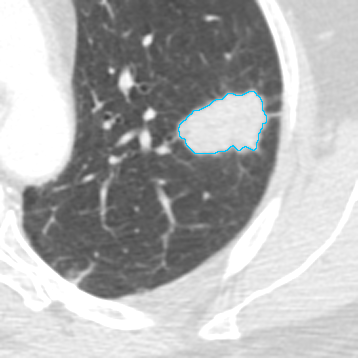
Chest CT, targeted axial slice, lung window (level -600, width 1600 HU).
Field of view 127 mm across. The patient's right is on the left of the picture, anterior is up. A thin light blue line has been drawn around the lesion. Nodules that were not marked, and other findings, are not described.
{"findings": "Solid mass in the lung, about 3.0 x 2.1 cm.", "appearance": "It is dense throughout, with no ground-glass part."}